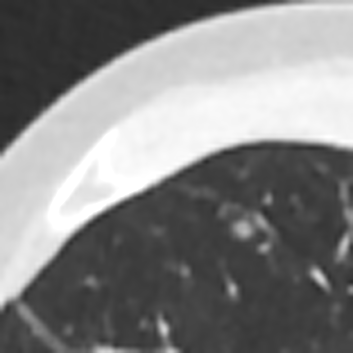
CT of the chest, four magnified axial slices from top to bottom, lung window (level -550, width 1400 HU).
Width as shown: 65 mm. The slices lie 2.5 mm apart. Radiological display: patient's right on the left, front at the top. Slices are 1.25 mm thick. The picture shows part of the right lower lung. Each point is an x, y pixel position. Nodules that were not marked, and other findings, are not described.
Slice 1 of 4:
A solid nodule is seen in the right lower lung; it measures about 4 mm on this slice. It is larger on the slices below. Position: (244, 231).
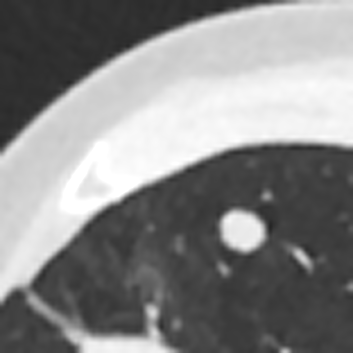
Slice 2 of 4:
Solid nodule in the lower zone of the right lung, about 9 mm. It is of uniform soft-tissue density and hides the vessels within it. It lies at (245, 233).
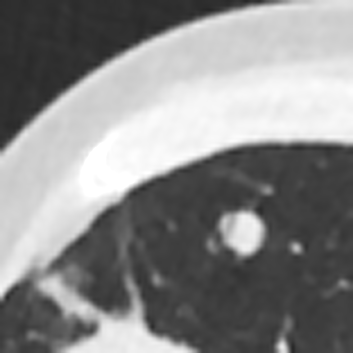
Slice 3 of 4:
Solid nodule in the lower zone of the right lung, about 9 mm. It lies at (246, 233).
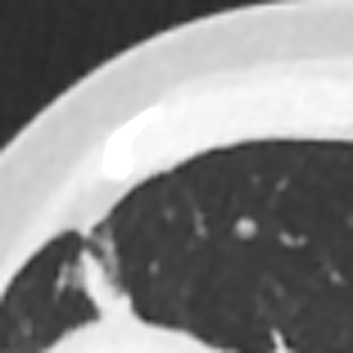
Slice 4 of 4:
A solid nodule is seen in the right lower lung; it measures about 4 mm on this slice. It is larger on the slices above. Position: (250, 231).
IMPRESSION: Solid nodule in the right lower lung. It has a volume of about 310 mm³ and a craniocaudal extent of 9 mm.